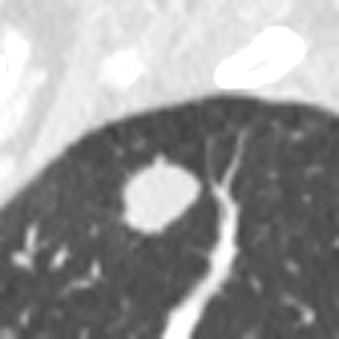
CT of the lungs, targeted sagittal reformat, lung window (level -550, width 1400 HU).
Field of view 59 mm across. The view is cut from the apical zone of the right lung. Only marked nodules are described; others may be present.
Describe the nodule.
Solid nodule in the apical zone of the right lung, about 1.4 x 1.0 cm.